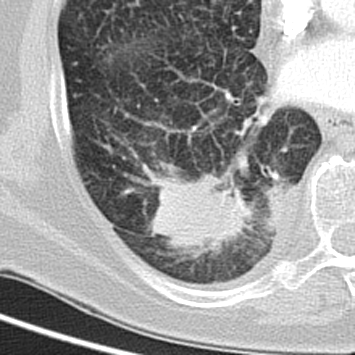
Chest CT, enlarged axial image, lung window (level -450, width 1500 HU).
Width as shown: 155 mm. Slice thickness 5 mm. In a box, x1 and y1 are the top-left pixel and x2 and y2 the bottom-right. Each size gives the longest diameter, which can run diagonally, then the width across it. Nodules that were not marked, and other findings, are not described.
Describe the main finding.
There is a solid mass in the lung, measuring about 42 by 31 mm.
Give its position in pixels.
Its bounding box is x1=153 y1=178 x2=248 y2=246.